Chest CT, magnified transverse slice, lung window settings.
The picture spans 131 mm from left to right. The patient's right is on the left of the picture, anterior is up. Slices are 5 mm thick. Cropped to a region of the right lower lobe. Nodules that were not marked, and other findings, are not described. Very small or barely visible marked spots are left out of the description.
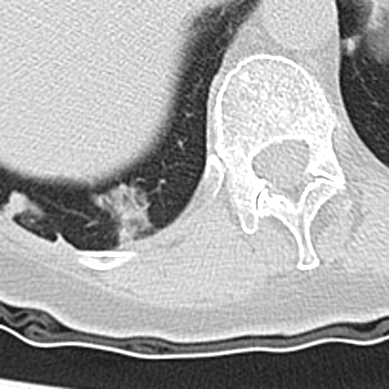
There is a solid nodule in the right lower lobe, measuring about 24 by 20 mm.